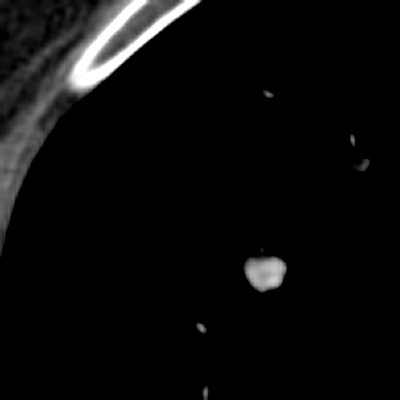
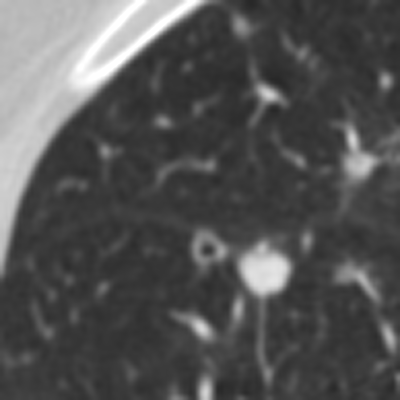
CT of the lungs, magnified axial image, shown in a soft-tissue window and a lung window.
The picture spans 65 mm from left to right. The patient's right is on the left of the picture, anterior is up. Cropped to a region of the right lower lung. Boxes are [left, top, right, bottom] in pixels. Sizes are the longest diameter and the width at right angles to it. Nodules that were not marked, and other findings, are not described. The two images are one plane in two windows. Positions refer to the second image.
{"findings": "This slice shows two pulmonary nodules. (1) Solid lung nodule, 0.9 x 0.9 cm, in the right lower zone, surrounded by aerated lung, within [239, 247, 292, 300]. (2) 0.5 x 0.4 cm lung nodule in the right lung, within [343, 153, 374, 176].", "impression": "Multiple pulmonary nodules, up to 0.9 cm here."}